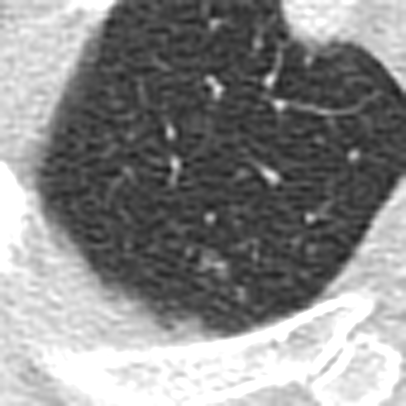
CT of the chest, targeted transverse slice, lung window (level -500, width 1500 HU).
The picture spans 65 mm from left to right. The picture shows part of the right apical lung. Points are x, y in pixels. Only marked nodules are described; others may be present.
Findings: This slice shows two pulmonary nodules. (1) 6 x 4 mm lung nodule in the right apical lung, at (210, 263). (2) Lung nodule, 4 mm, in the right apical zone, at (245, 296).
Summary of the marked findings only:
Two pulmonary nodules, the largest 6 mm on this slice.